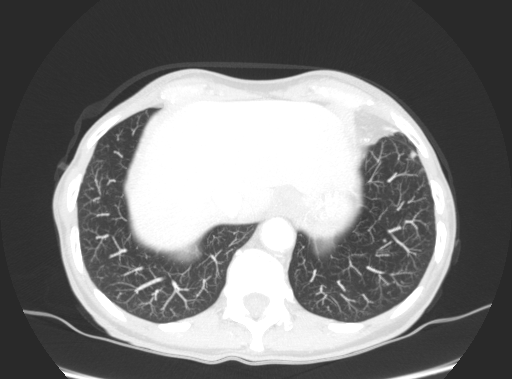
Thoracic CT with intravenous contrast, 10 mm axial MIP, lung window.
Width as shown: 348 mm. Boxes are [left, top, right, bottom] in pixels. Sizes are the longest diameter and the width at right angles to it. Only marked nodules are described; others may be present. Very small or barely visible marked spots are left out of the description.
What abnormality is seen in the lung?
This projection shows a nodule of about 0.9 x 0.7 cm in the left lower lung, anterior.
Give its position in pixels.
It lies within [409, 149, 418, 161].